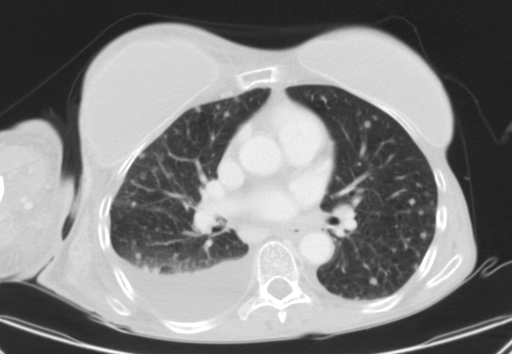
CT of the chest, contrast-enhanced, axial slice, lung window settings.
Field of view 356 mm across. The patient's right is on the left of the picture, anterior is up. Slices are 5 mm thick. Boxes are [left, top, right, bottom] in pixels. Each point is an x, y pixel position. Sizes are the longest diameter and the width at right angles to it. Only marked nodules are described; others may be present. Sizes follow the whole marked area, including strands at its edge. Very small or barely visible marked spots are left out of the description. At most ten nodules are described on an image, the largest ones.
{"findings": "This slice shows many nodules. (1) 6 by 4 mm nodule in the right lung, at (134, 205). (2) Nodule, 6 by 4 mm, in the right lung, posterior, within [134, 253, 140, 261]. (3) Nodule, 6 mm, in the right mid zone, subpleural, within [140, 173, 147, 179]. (4) 15 by 7 mm cluster of touching nodules or irregular nodule in the right lung, posterior, abutting the pleura, within [140, 264, 160, 273]. (5) Nodule, 5 mm, in the right lung, anterior, abutting the pleura, within [195, 107, 201, 113]. (6) 5 mm nodule in the right lung, anterior, within [233, 97, 239, 103]. (7) Nodule, 7 by 4 mm, in the left mid zone, anteriorly, peripheral, within [364, 120, 371, 129]. (8) 7 mm nodule in the left mid zone, posterior, subpleural, within [369, 276, 377, 286]. (9) 5 mm nodule in the left mid lung, away from the chest wall, within [408, 198, 414, 204]. (10) 7 mm nodule in the left mid lung, peripheral, within [420, 229, 427, 239]."}